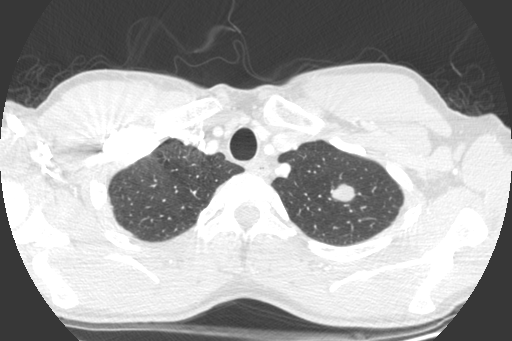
CT of the lungs, axial slice, lung window (level -600, width 1500 HU).
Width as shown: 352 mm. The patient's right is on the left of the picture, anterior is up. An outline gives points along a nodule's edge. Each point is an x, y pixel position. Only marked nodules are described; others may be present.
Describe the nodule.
Solid pulmonary nodule in the upper zone of the left lung, about 1.6 x 1.3 cm.
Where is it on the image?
Its outline runs through (341, 184) (333, 191) (332, 196) (340, 201) (346, 202) (355, 196) (354, 190) (346, 184).